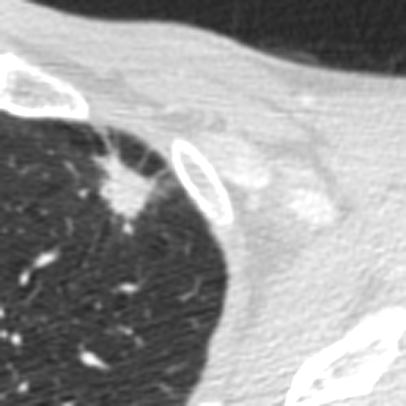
Chest CT, targeted transverse slice, lung window.
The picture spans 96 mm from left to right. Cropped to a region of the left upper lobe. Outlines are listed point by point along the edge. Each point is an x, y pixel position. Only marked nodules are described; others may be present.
Description: There is a solid lung nodule in the left upper lobe, measuring about 21 x 15 mm. Its outline runs through (94, 154) (91, 157) (101, 176) (101, 203) (116, 218) (123, 234) (133, 235) (159, 180) (143, 173) (117, 151).
IMPRESSION: Solid lung nodule in the left upper lobe, 21 mm.